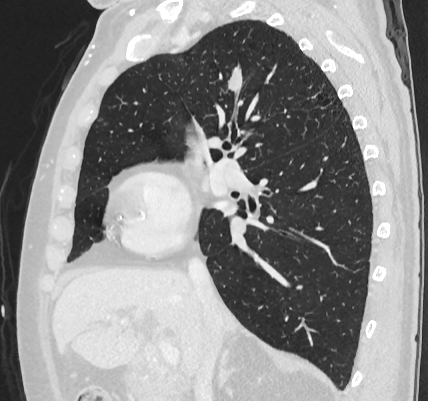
Chest CT with intravenous contrast, sagittal reformatted image, lung window settings.
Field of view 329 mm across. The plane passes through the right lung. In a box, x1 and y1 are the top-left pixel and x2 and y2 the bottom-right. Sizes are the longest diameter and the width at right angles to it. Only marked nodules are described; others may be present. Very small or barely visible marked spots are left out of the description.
Solid lung nodule in the upper zone of the right lung, about 19 by 14 mm. Position: x1=228 y1=68 x2=242 y2=90.